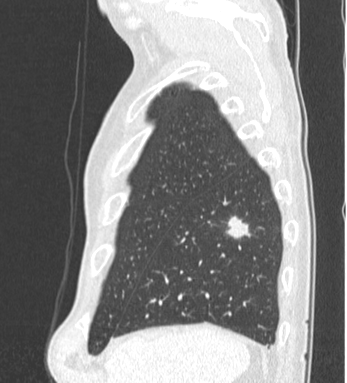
Thoracic CT with intravenous contrast, sagittal reformatted image, lung window settings.
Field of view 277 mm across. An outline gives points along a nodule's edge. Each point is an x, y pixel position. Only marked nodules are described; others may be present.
{"findings": "Solid nodule in the lung, posteriorly, about 2.0 x 1.6 cm.", "appearance": "It is of uniform soft-tissue density and hides the vessels within it.", "position": "Its outline runs through 229,221 230,225 229,229 227,231 231,236 240,237 244,234 250,234 248,229 249,225 248,224 244,224 238,218 232,218."}